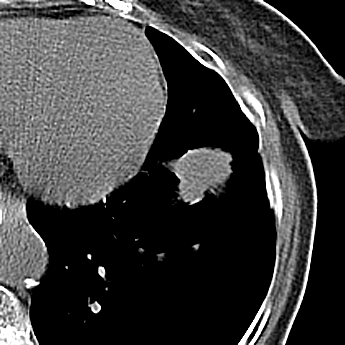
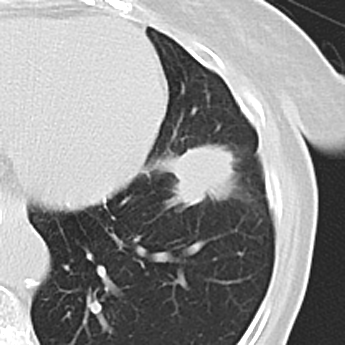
CT of the chest, targeted axial slice, mediastinal window, then lung window.
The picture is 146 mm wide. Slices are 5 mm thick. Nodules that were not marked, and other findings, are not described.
- Findings: There is a solid mass in the lung, close to the pleura, measuring about 35 by 30 mm.
- Appearance: It is of uniform soft-tissue density and hides the vessels within it.
- Impression: 35 mm solid mass in the lung.